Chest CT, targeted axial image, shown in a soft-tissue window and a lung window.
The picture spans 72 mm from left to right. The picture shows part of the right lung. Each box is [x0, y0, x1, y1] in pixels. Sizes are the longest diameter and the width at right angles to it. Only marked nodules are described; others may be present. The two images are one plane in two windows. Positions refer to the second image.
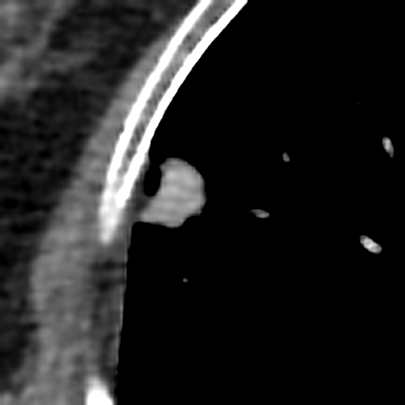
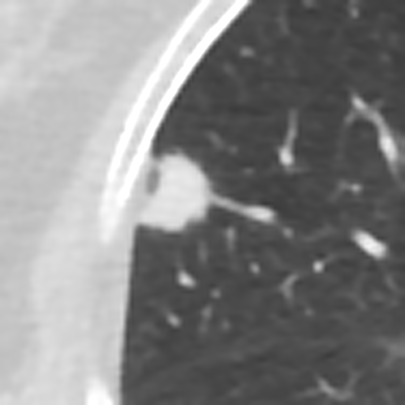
Findings: A solid nodule is seen in the right lung, in contact with the chest wall pleura; it measures about 1.5 x 1.3 cm on this slice. It is dense throughout, with no ground-glass part. It is of soft-tissue attenuation, about 10 HU. Position: [138, 155, 210, 236].
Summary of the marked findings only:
Solid nodule in the right lung, 1.5 cm.